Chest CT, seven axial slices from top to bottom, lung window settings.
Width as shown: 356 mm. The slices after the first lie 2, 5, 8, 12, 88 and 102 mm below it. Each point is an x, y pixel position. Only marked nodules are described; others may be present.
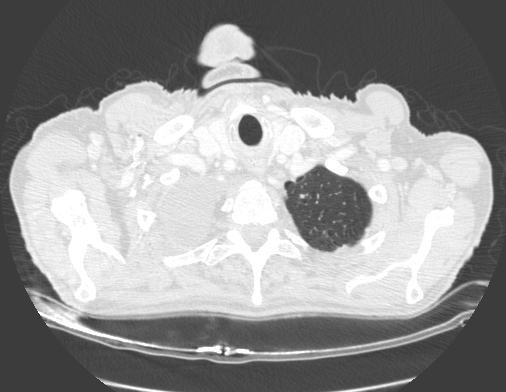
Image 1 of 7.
This slice shows two pulmonary nodules. (1) Nodule, 5 x 3 mm, in the left lung, at (302, 196). (2) 10 x 4 mm solid nodule in the left lung, posterior, at (346, 246).
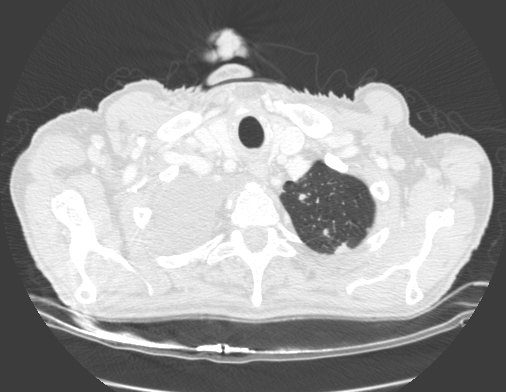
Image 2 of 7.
Three nodules are seen on this slice. (1) 6 mm nodule in the left lung, at (302, 197). (2) 5 mm solid nodule in the left lung, posteriorly, at (325, 232). (3) 11 x 7 mm solid nodule in the left lung, posterior, at (342, 249).
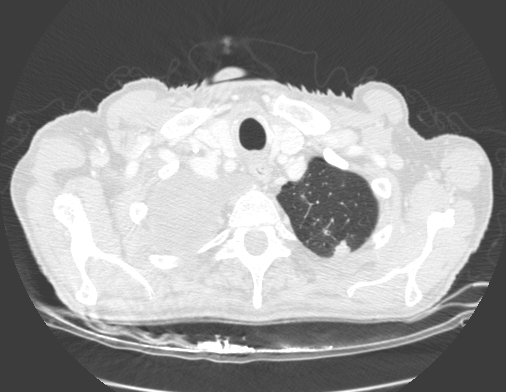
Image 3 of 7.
This slice shows three pulmonary nodules. (1) Nodule, 3 mm, in the left lung, at (303, 196). (2) 4 mm solid nodule in the left lung, posteriorly, at (325, 231). (3) Solid nodule, 16 x 10 mm, in the left lung, posterior, at (342, 250).
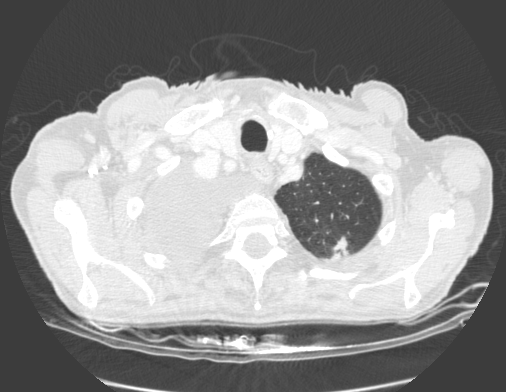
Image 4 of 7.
An irregular solid nodule is seen in the left lung, posteriorly, against the costal pleura; it measures about 19 x 12 mm on this slice. It is dense throughout, with no ground-glass part. It lies at (342, 245).
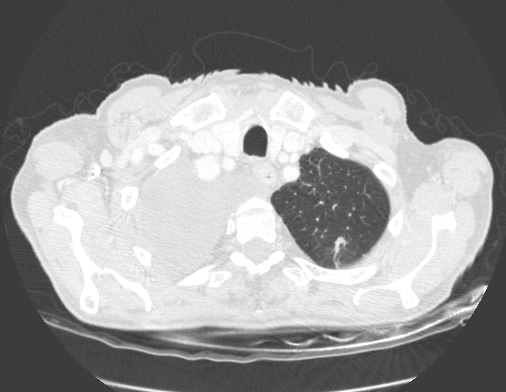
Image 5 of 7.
A solid nodule is seen in the left lung, posteriorly; it measures about 13 x 8 mm on this slice. It is larger on the slices above. Position: (340, 241).
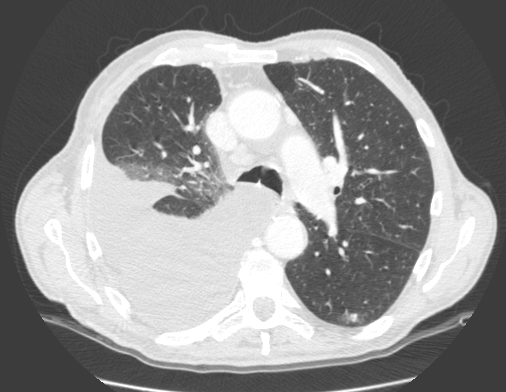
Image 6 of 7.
There is a solid mass in the left lung, posterior, measuring about 9 mm. It is larger on the slices below. Location on the image: (353, 318).
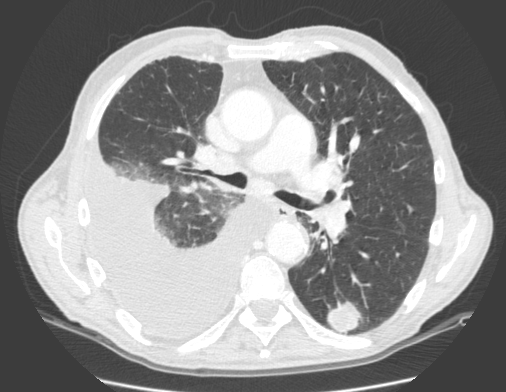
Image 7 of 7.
There is a solid mass in the left lung, posteriorly, abutting the pleura, measuring about 25 x 21 mm. It lies at (344, 318).
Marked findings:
Four nodules are seen on these slices in the left lung.